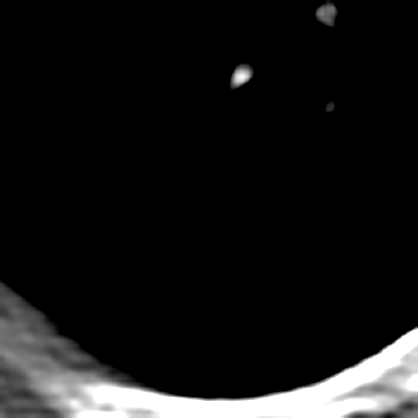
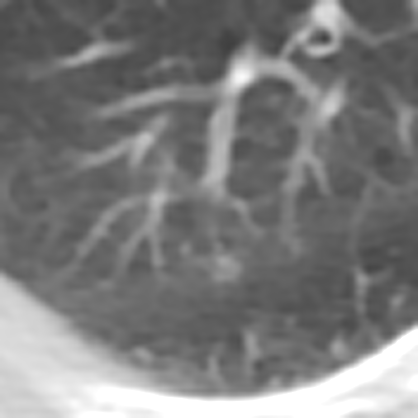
Thoracic CT, enlarged transverse slice, shown in a soft-tissue window and a lung window.
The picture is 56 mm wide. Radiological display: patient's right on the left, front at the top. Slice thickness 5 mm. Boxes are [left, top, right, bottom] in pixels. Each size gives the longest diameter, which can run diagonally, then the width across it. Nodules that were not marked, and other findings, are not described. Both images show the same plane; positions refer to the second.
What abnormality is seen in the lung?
A nodule is seen in the lung; it measures about 4 mm on this slice.
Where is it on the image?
Its bounding box is [214, 258, 241, 282].